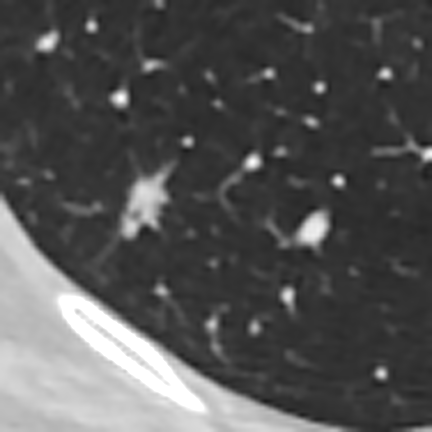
CT of the lungs, enlarged transverse slice, lung window (level -450, width 1500 HU).
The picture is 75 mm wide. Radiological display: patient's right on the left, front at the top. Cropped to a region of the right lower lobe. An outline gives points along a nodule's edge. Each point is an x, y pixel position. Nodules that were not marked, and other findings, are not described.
{"findings": "This slice shows a solid lung nodule of about 9 mm in the right lower lobe, peripheral.", "appearance": "It is dense throughout, with no ground-glass part.", "position": "Its edge follows 142,179 134,185 129,213 156,229 169,196 159,180.", "impression": "Solid lung nodule in the right lower lobe, 8 mm in average diameter."}